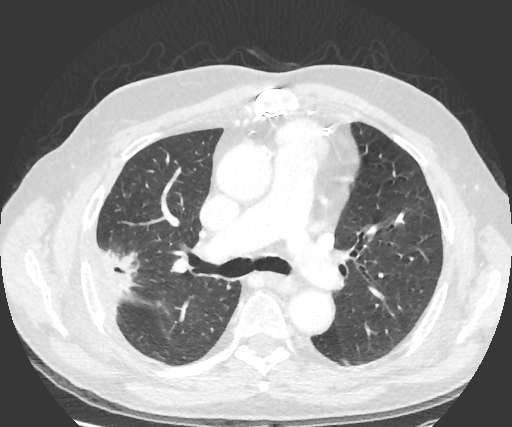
Chest CT, contrast-enhanced, axial image, lung window (level -600, width 1500 HU).
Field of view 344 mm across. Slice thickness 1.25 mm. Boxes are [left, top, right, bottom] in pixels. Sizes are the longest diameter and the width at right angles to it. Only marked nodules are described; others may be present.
Solid mass in the right lung, abutting the pleura, about 50 by 29 mm. A small air space lies inside it, an air bronchogram or a cavity. Location on the image: [98, 247, 139, 319].